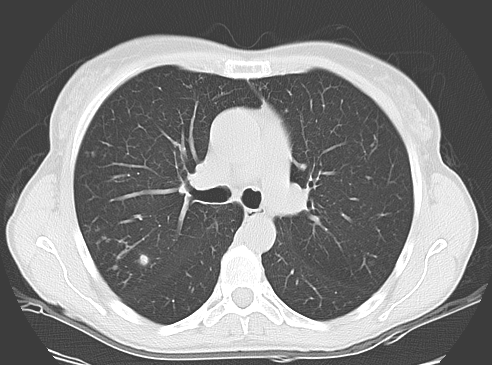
Chest CT, non-contrast, axial image, lung window settings.
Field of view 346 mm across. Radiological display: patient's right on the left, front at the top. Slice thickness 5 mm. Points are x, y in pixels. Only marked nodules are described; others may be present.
FINDINGS: This slice shows two pulmonary nodules. (1) Pulmonary nodule, 0.5 x 0.4 cm, in the mid zone of the right lung, posterior, at (114, 268). (2) 0.8 x 0.7 cm solid pulmonary nodule in the right mid zone, posteriorly, at (143, 260).
Summary: Two pulmonary nodules in the right lung, the largest 0.8 cm on this slice.